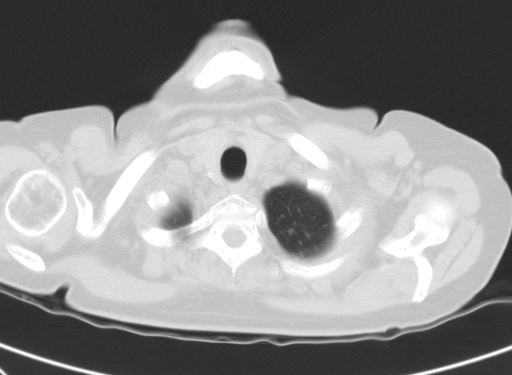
Chest CT, series of five axial images, cranial to caudal, lung window.
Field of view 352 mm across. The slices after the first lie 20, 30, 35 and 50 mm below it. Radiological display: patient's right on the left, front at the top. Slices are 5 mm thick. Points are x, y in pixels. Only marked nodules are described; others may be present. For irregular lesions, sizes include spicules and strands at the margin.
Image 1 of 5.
No nodule is marked on this slice.
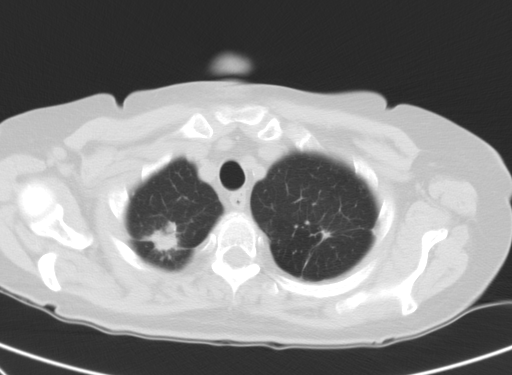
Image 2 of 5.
This slice shows two pulmonary nodules. (1) 26 by 21 mm solid mass in the right upper lobe, at (164, 239). (2) Nodule, 9 by 7 mm, away from the chest wall, at (326, 234).
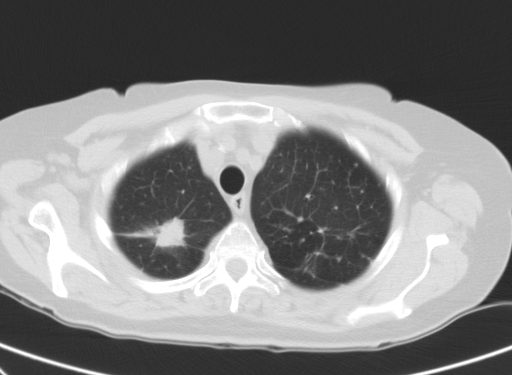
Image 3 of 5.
A solid mass is seen in the right upper lobe; it measures about 26 by 22 mm on this slice. Position: (172, 234).
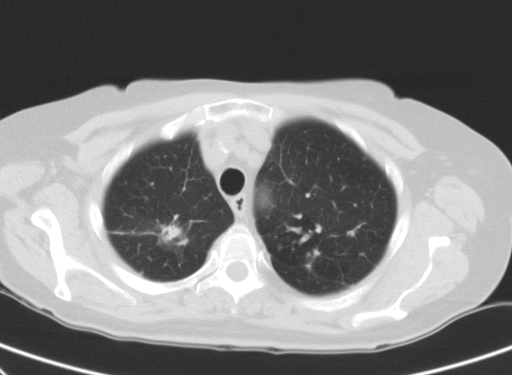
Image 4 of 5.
Solid mass in the right upper lobe, about 14 by 11 mm. Position: (173, 232).
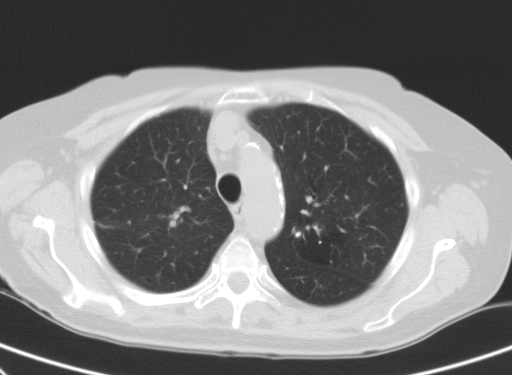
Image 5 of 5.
No marked nodule on this slice.
Conclusion: These slices show two nodules.